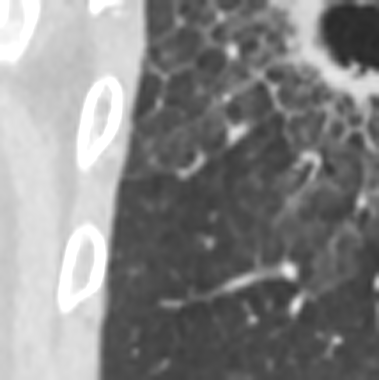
Thoracic CT, coronal reconstruction, magnified, lung window.
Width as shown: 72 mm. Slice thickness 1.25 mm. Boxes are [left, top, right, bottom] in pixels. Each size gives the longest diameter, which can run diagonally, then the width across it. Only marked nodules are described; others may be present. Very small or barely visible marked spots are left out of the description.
A solid nodule is seen in the lung; it measures about 3 mm on this plane. It is of uniform soft-tissue density and hides the vessels within it. Position: [229, 127, 244, 141].